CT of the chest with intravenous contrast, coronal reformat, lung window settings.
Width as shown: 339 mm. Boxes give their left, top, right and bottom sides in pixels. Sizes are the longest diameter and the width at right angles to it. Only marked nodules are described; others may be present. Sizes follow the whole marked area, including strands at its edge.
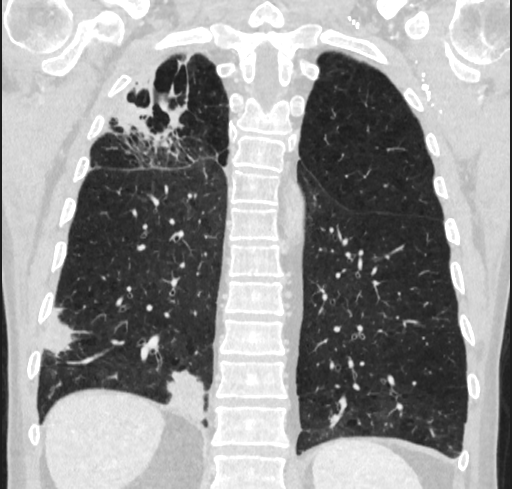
This plane shows two pulmonary lesions. (1) 2.7 x 1.8 cm solid lung mass in the lower zone of the right lung, within left=45, top=312, right=71, bottom=351. (2) Solid lung mass, 3.6 x 2.8 cm, in the right basal zone, within left=167, top=373, right=203, bottom=419.